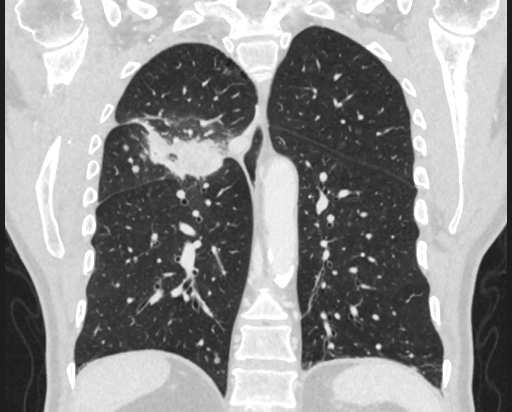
CT of the lungs, coronal reformatted image, lung window.
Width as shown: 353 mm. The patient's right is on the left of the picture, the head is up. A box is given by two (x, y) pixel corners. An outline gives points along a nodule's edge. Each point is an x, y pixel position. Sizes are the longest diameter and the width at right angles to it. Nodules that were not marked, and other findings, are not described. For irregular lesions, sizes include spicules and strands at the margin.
This plane shows at least two lesions. (1) Solid lung nodule, 6 mm, in the right upper lobe, within (132, 165)-(139, 172). (2) Group of merging nodules or irregular mass, 65 x 34 mm, in the right upper lobe, outline (140, 121) (151, 148) (147, 157) (180, 177) (203, 176) (221, 167) (221, 148) (211, 139) (180, 141) (174, 136) (170, 141).